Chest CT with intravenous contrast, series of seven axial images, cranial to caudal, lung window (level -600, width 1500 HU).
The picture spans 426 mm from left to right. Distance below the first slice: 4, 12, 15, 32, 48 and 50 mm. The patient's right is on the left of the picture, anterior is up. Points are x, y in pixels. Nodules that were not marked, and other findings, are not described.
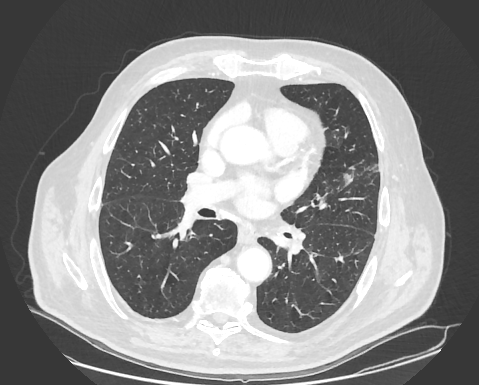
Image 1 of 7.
This slice shows a nodule of about 6 mm in the left mid zone, surrounded by aerated lung. Location on the image: (347, 177).
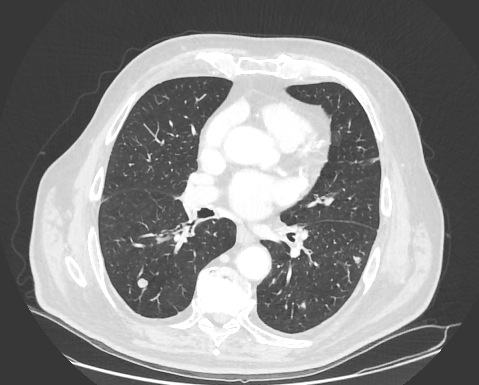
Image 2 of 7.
There are three pulmonary nodules on this slice. (1) 11 by 10 mm solid nodule in the right mid lung, posterior, surrounded by aerated lung, at (142, 284). (2) 5 mm nodule in the left mid zone, posteriorly, at (303, 306). (3) 7 by 5 mm nodule in the mid zone of the left lung, subpleural, at (358, 260).
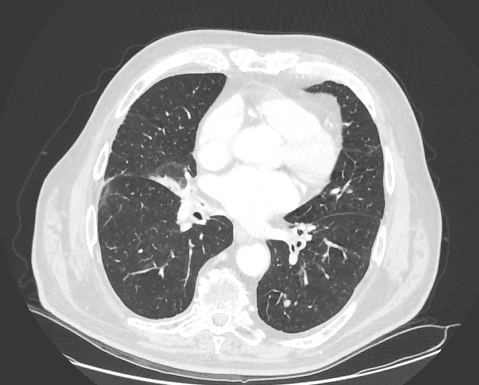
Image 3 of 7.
There is a nodule in the left lung, posterior, away from the chest wall, measuring about 7 mm. Position: (287, 303).
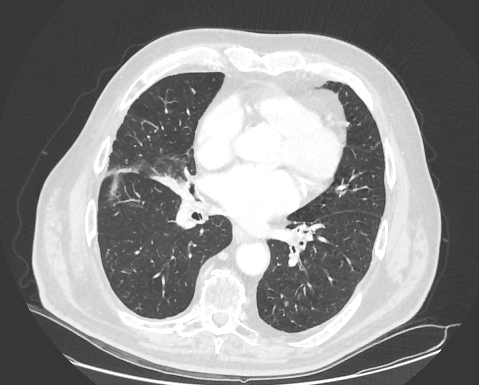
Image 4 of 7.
Nodule in the left lung, posterior, about 6 by 3 mm. This slice passes near its lower edge. It lies at (287, 303).
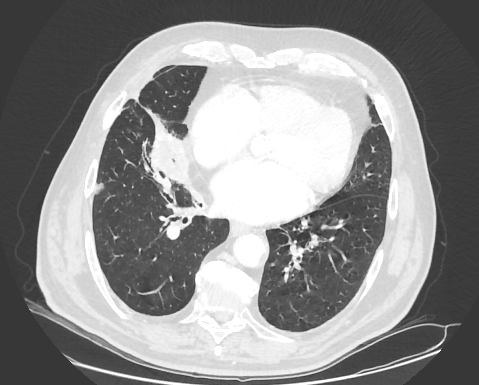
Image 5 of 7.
There are two pulmonary nodules on this slice. (1) 12 by 7 mm subsolid nodule in the right lower lung, at (101, 187). (2) 4 mm nodule in the left lower zone, at (273, 264).
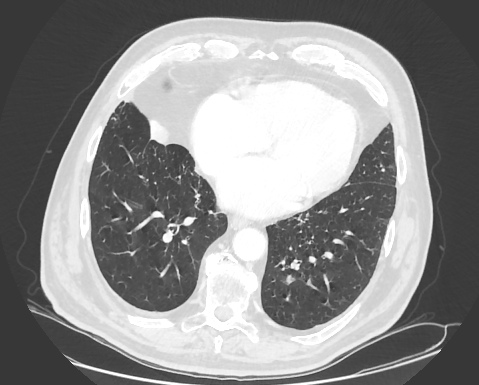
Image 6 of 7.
Solid nodule in the left lower lobe, posteriorly, about 8 mm. Position: (289, 279).
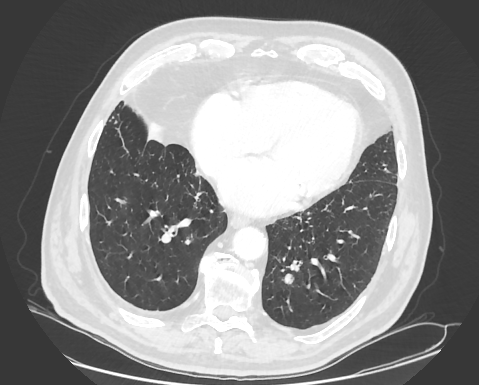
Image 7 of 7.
A round solid nodule is seen in the left lower lobe, posteriorly, surrounded by aerated lung; it measures about 10 by 9 mm on this slice. Position: (289, 279).
Conclusion: Multiple pulmonary nodules in both lungs.